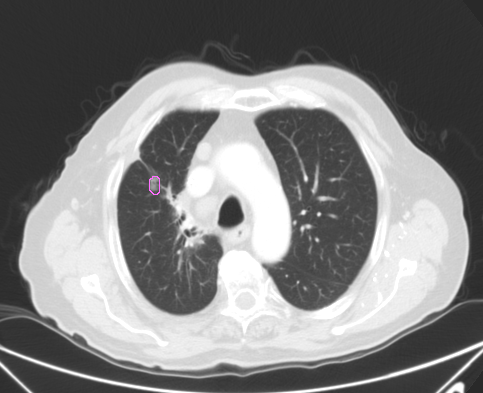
CT of the chest, transverse slice, lung window (level -550, width 1400 HU).
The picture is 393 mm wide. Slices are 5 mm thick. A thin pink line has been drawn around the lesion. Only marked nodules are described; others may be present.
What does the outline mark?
This slice shows a nodule of about 14 by 8 mm in the right upper lobe.